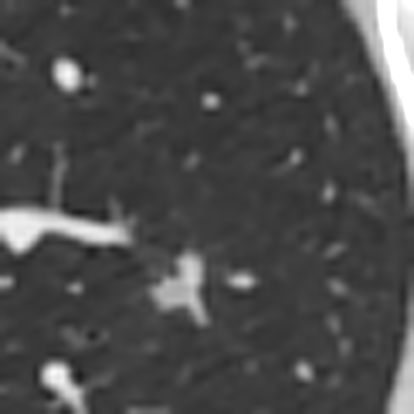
CT of the lungs, transverse slice, magnified, lung window (level -450, width 1500 HU).
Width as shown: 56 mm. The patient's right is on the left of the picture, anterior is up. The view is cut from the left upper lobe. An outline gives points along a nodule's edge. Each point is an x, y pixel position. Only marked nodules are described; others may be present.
{"findings": "A solid lung nodule is seen in the left upper lobe, surrounded by aerated lung; it measures about 0.8 x 0.6 cm on this slice.", "position": "200,259 184,260 158,286 156,299 165,310 185,311 202,301."}